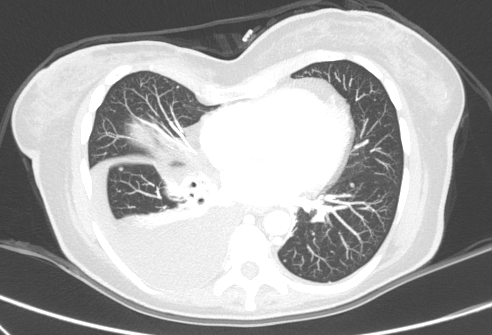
CT of the chest with intravenous contrast, 11 mm axial MIP, lung window settings.
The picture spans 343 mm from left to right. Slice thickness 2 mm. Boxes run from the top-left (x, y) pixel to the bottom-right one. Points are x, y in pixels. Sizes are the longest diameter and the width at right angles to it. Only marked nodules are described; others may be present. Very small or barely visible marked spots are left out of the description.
This projection shows at least three nodules. (1) Nodule, 5 mm, in the right lung, at (121, 169). (2) 5 mm nodule in the left lower lobe, within (340, 192) to (346, 198). (3) 5 mm nodule in the left lower lobe, at (353, 186).